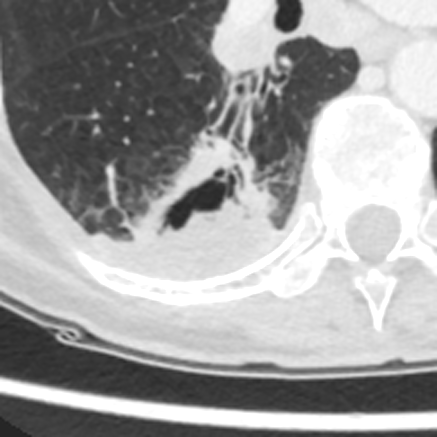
CT of the lungs, enlarged axial slice, lung window settings.
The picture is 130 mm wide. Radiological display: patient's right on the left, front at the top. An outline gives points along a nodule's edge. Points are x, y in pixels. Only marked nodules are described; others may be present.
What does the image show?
A cavitating mass is seen in the lung; it measures about 5.8 x 4.4 cm on this slice.
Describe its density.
It contains an air-filled cavity.
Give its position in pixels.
Outline: (278, 199) (256, 179) (254, 154) (204, 126) (178, 170) (122, 219) (119, 230) (88, 239) (104, 258) (142, 272) (178, 278) (219, 274) (280, 240) (274, 224).